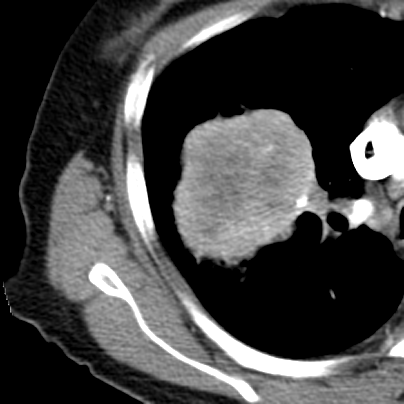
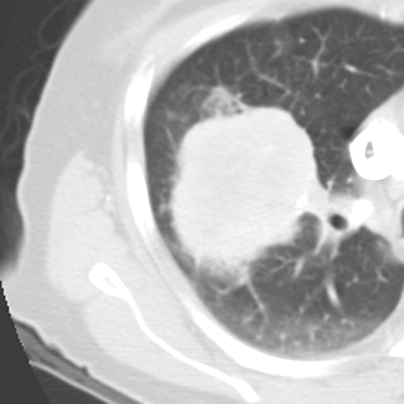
CT of the lungs, enlarged axial slice, mediastinal window, then lung window.
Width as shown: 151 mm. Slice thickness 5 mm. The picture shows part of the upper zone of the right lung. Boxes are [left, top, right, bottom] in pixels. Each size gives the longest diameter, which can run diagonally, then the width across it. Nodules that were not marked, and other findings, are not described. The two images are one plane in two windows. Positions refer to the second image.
Description: There is a solid mass in the upper zone of the right lung, measuring about 75 x 60 mm. It is of soft-tissue attenuation, about 70 HU. Location on the image: [168, 89, 327, 287].
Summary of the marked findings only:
Upper zone of the right lung: solid mass, 75 mm.